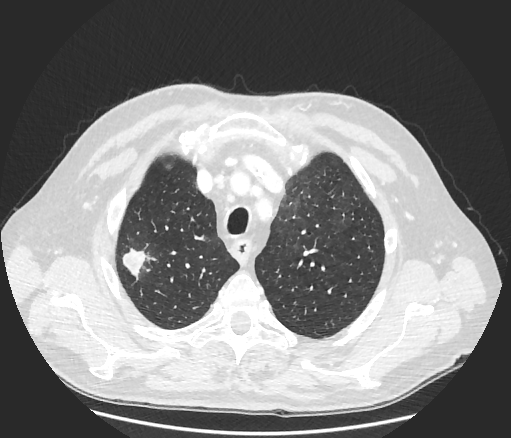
Chest CT with intravenous contrast, axial image, lung window settings.
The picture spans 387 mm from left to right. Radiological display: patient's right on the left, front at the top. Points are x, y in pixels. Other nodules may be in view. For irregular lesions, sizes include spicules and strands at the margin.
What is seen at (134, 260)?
Solid lung nodule in the right upper lobe, about 26 x 25 mm.